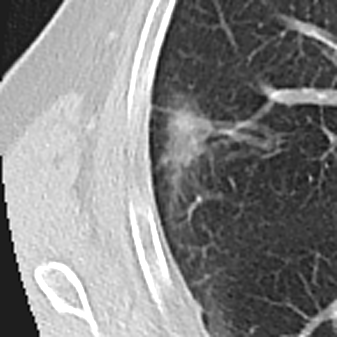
Thoracic CT, targeted axial image, lung window settings.
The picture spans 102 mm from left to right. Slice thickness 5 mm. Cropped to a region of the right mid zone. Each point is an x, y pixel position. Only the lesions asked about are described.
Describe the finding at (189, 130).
Solid nodule in the right mid lung, about 20 by 13 mm.